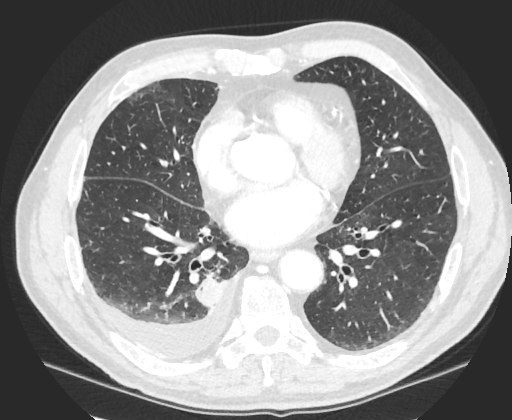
Chest CT with intravenous contrast, axial slice, lung window settings.
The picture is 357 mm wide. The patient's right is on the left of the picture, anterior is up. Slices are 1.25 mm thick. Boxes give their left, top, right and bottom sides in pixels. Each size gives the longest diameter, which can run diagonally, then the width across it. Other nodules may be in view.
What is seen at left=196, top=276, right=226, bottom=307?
Solid pulmonary nodule in the right lower lobe, posterior, about 2.5 x 2.0 cm. It is dense throughout, with no ground-glass part.